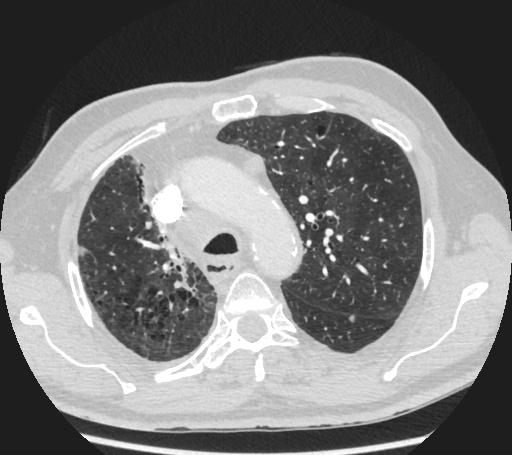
Thoracic CT, axial image, lung window settings.
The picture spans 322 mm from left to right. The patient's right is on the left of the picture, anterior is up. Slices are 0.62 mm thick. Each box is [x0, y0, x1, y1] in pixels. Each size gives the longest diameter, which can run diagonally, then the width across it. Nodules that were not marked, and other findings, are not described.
On this image: A nodule is seen in the left lung, posterior; it measures about 0.4 x 0.4 cm on this slice. It lies within [348, 316, 354, 322].